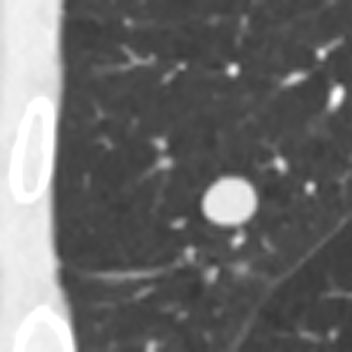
Thoracic CT, targeted sagittal reformat, lung window.
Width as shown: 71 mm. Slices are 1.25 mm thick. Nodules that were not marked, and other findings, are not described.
Description: Solid nodule in the lung, about 10 x 9 mm. It is dense throughout, with no ground-glass part.
Summary: 10 mm solid nodule in the lung.